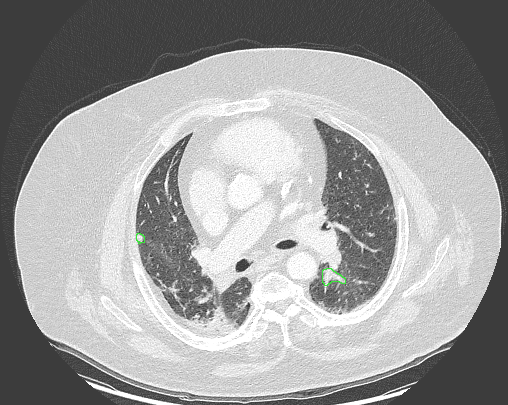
CT of the lungs, transverse slice, lung window.
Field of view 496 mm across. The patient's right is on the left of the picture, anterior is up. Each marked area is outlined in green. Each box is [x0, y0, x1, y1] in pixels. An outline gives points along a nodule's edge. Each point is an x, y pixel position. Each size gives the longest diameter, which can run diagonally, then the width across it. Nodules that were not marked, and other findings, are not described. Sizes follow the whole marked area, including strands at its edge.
Two nodules are seen on this slice. (1) 0.8 x 0.6 cm solid nodule in the mid zone of the right lung, abutting the pleura, within [137, 234, 143, 242]. (2) Solid mass, 2.4 x 1.6 cm, in the left lung, posterior, outline 323,271 323,281 325,284 331,280 339,280 344,282 343,278 330,269 327,269.